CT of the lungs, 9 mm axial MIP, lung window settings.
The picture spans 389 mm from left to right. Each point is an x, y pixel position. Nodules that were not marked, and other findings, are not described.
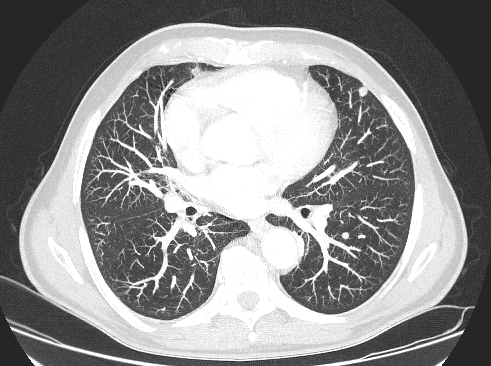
Findings: A solid pulmonary nodule is seen in the mid zone of the left lung, anteriorly; it measures about 9 x 7 mm on this projection. It lies at (363, 92).
Summary: Solid pulmonary nodule in the left mid lung, 8 mm in average diameter.